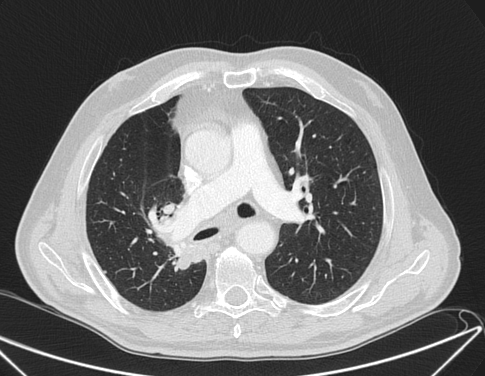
CT of the chest, six axial slices from top to bottom, lung window.
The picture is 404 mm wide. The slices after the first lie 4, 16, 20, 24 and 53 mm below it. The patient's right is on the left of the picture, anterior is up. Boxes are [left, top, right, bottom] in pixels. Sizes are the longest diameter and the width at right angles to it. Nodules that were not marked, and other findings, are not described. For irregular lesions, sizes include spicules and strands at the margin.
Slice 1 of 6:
There is a solid nodule in the right mid lung, measuring about 20 x 16 mm. Its bounding box is [177, 250, 200, 268].
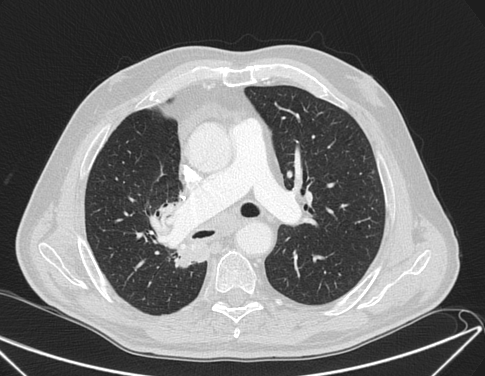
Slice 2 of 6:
At this level it is about 28 x 19 mm. It is dense throughout, with no ground-glass part. It lies within [179, 241, 209, 266].
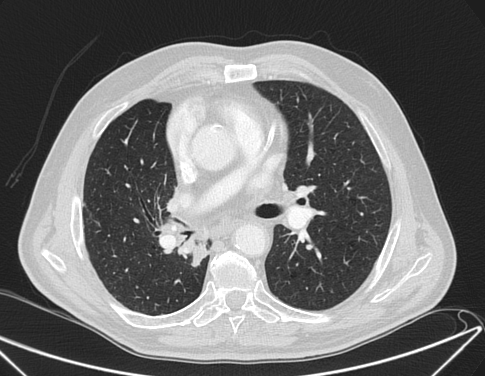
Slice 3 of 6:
The nodule measures about 28 x 19 mm here. Location on the image: [187, 233, 208, 266].
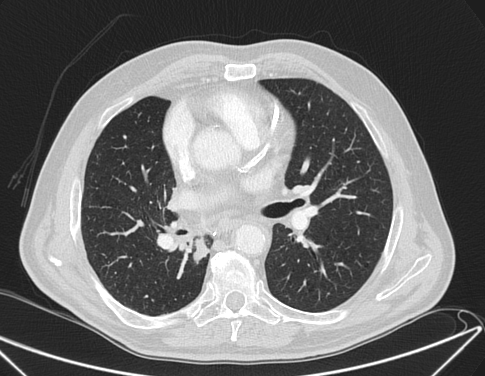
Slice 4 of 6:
About 19 x 14 mm here. Location on the image: [194, 238, 209, 259].
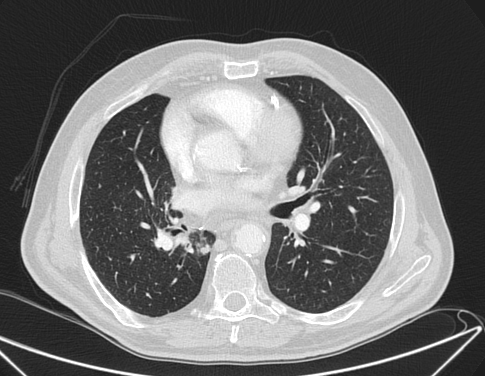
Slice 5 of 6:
About 8 x 6 mm here. It lies within [202, 246, 210, 253].
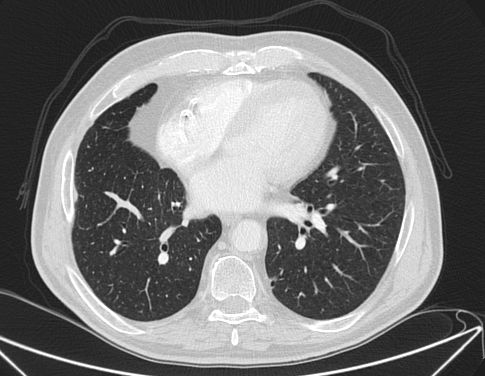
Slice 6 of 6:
No nodule is recorded at this level.
Conclusion: Solid nodule in the right mid zone, up to 28 mm on these images.